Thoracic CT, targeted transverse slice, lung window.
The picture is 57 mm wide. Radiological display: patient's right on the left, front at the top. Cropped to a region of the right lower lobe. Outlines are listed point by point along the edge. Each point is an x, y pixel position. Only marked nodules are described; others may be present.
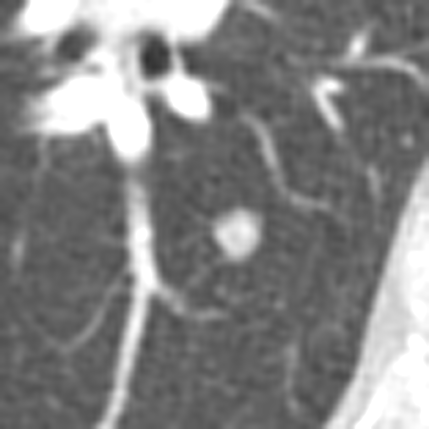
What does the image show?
There is a solid nodule in the right lower lobe, surrounded by aerated lung, measuring about 0.8 x 0.6 cm.
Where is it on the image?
Outline: (254, 209) (220, 224) (220, 248) (229, 263) (243, 263) (263, 248) (268, 222).